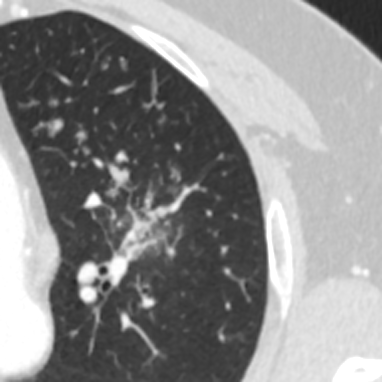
Thoracic CT, four enlarged axial slices from top to bottom, lung window (level -500, width 1500 HU).
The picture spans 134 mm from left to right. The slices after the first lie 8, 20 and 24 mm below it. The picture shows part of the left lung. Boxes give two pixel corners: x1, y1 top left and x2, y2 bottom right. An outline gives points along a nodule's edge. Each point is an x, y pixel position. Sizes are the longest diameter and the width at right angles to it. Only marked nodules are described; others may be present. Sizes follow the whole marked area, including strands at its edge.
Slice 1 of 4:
This slice shows two pulmonary nodules. (1) 7 by 4 mm pulmonary nodule in the left lung, surrounded by aerated lung, within x1=50 y1=121 x2=63 y2=138. (2) Solid pulmonary nodule, 19 by 9 mm, in the left lung, within x1=127 y1=214 x2=156 y2=260.
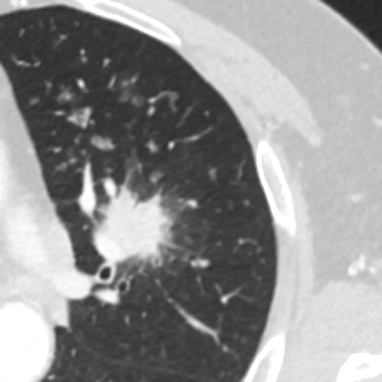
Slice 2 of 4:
Solid pulmonary nodule in the left lung, about 29 by 25 mm. It is dense throughout, with no ground-glass part. Location on the image: x1=97 y1=189 x2=172 y2=260.
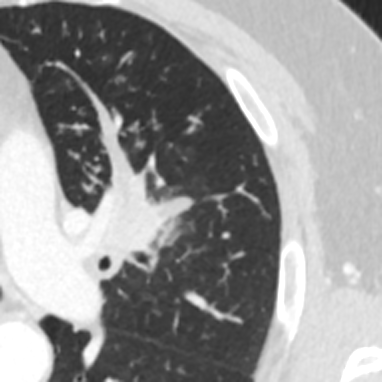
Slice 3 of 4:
There is an irregularly shaped solid mass in the left lung, measuring about 56 by 33 mm. Outline: 97,103 105,140 115,163 117,212 103,246 121,260 149,250 162,224 189,207 190,200 153,205 148,200 144,176 134,177 118,146 116,128.
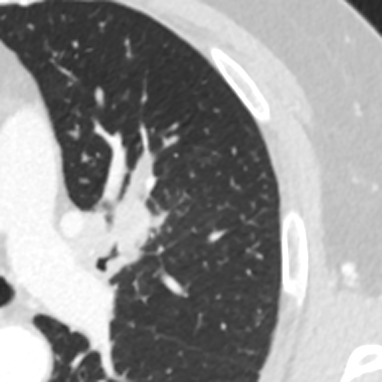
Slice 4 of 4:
There is a solid mass in the left lung, measuring about 38 by 14 mm. Its bounding box is x1=113 y1=152 x2=152 y2=260.
Summary: These slices show multiple lesions in the left lung.